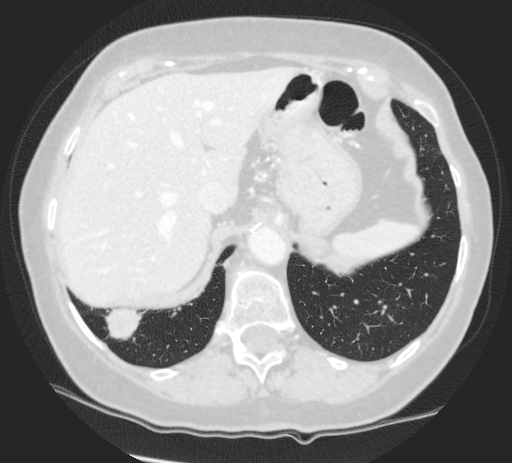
Chest CT with intravenous contrast, whole-chest slice followed by magnified views.
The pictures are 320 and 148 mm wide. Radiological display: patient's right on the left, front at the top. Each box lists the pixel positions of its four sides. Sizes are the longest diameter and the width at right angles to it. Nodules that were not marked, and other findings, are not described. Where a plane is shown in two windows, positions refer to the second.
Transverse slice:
A solid nodule is seen in the basal zone of the right lung; it measures about 28 by 22 mm on this slice. Position: left=104, top=309, right=145, bottom=341.
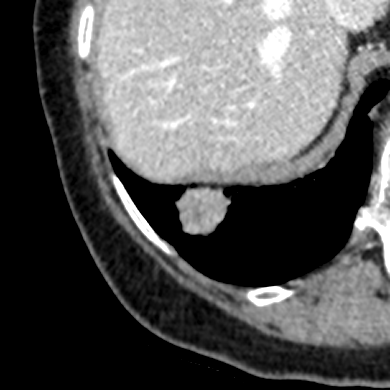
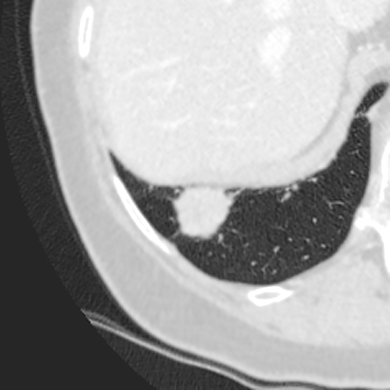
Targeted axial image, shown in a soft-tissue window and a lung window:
It measures about 28 by 22 mm on this slice. It is dense throughout, with no ground-glass part. On the soft-tissue window it remains visible, about 70 HU. Position: left=172, top=188, right=239, bottom=241.
Impression: Solid nodule in the right basal lung, up to 28 mm on these images.